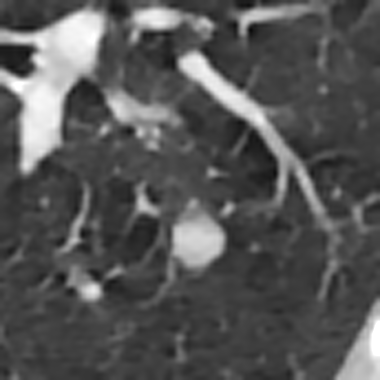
Thoracic CT, three magnified axial slices from top to bottom, lung window.
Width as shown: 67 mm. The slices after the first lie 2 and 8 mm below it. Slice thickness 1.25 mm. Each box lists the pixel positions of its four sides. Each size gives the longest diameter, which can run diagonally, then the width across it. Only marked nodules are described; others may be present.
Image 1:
Solid nodule in the lung, away from the chest wall, about 13 x 10 mm. Its bounding box is left=172, top=200, right=229, bottom=273.
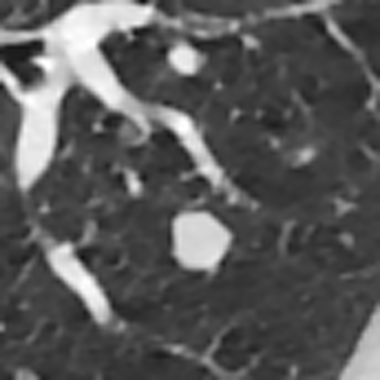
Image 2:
It measures about 12 x 11 mm on this slice. Position: left=172, top=212, right=233, bottom=273.
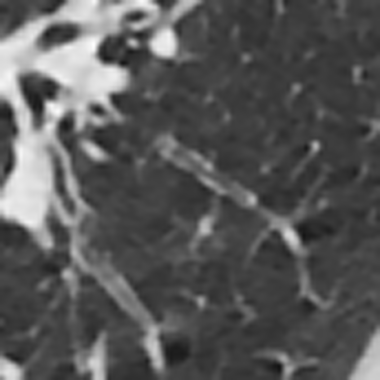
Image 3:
It measures about 8 x 6 mm on this slice. It is larger on the slices above. Position: left=187, top=210, right=224, bottom=251.
Impression: Solid nodule in the lung. It has a volume of about 830 mm³ and a craniocaudal extent of 10 mm.